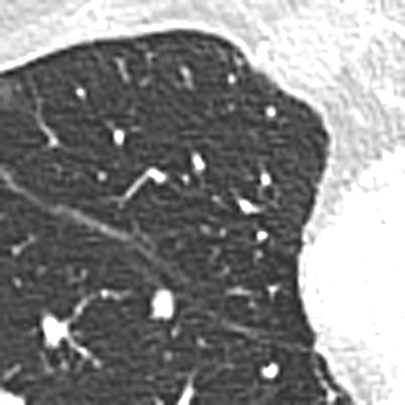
Thoracic CT, enlarged axial image, lung window (level -600, width 1500 HU).
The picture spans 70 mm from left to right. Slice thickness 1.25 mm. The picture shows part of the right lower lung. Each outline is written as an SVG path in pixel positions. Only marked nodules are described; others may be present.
{"findings": "There is a nodule in the lower zone of the right lung, away from the chest wall, measuring about 5 mm.", "position": "Its edge follows M168 293L156 296L154 318L174 317Z.", "impression": "5 mm nodule in the lower zone of the right lung."}